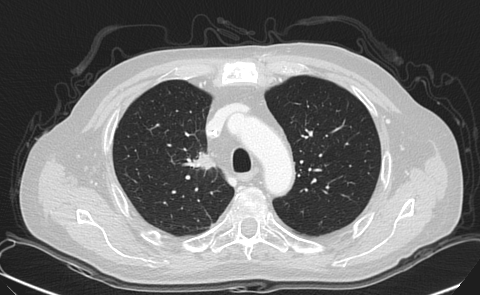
Thoracic CT, contrast-enhanced, transverse slice, lung window.
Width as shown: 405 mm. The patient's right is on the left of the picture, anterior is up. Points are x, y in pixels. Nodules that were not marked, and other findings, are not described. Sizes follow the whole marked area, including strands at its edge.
FINDINGS: There is a solid nodule in the right upper lobe, abutting the mediastinal or hilar structures, measuring about 20 x 15 mm. Location on the image: (204, 160).